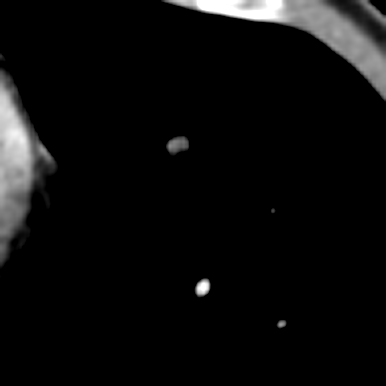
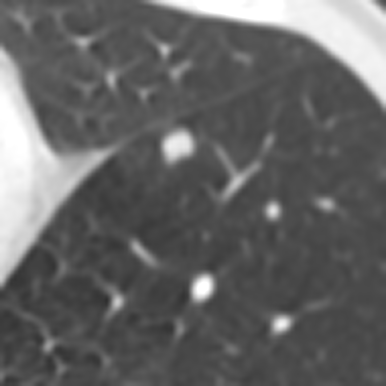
CT of the chest, one nodule in several planes.
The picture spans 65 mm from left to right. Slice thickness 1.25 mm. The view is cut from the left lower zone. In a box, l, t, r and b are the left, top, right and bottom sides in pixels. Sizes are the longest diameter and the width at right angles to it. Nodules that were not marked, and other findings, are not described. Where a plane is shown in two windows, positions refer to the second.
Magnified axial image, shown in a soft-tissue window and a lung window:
A nodule is seen in the lower zone of the left lung, surrounded by aerated lung; it measures about 6 mm on this slice. Its bounding box is l=163, t=130, r=194, b=165.
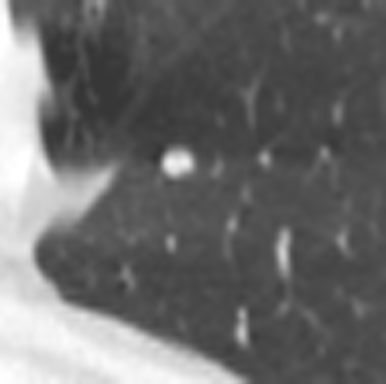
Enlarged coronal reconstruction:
This plane shows a nodule of about 6 mm in the left lower lung. Its bounding box is l=165, t=148, r=194, b=176.
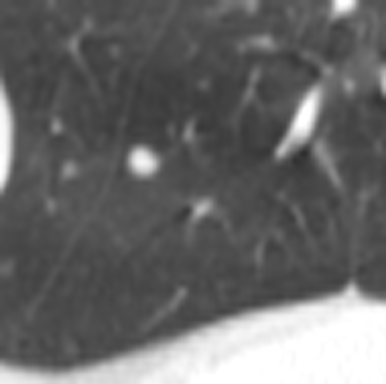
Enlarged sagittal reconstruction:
A nodule is seen in the left lower zone; it measures about 6 mm on this plane. Location on the image: l=130, t=148, r=159, b=176.
IMPRESSION: Nodule in the left lower zone. It measures 6 mm on its widest slice and 5 mm from top to bottom, volume about 100 mm³.